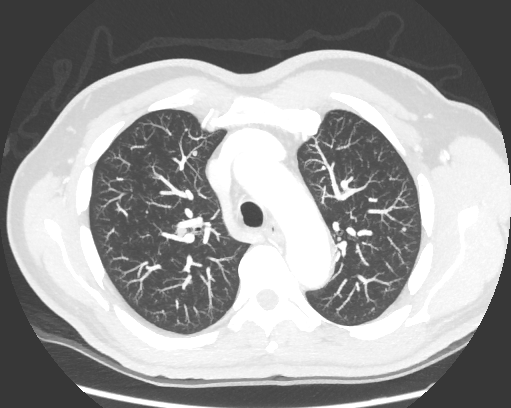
Thoracic CT, axial MIP over 10 mm, lung window (level -600, width 1500 HU).
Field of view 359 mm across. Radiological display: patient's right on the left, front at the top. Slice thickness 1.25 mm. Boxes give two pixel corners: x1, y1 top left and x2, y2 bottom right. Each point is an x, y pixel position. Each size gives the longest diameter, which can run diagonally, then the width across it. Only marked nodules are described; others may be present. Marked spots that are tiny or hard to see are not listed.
At least two nodules are seen on this projection. (1) Nodule, 0.5 x 0.5 cm, in the right upper lung, anteriorly, within x1=191 y1=150 x2=197 y2=156. (2) Nodule, 0.4 x 0.4 cm, in the left upper lung, at (404, 230).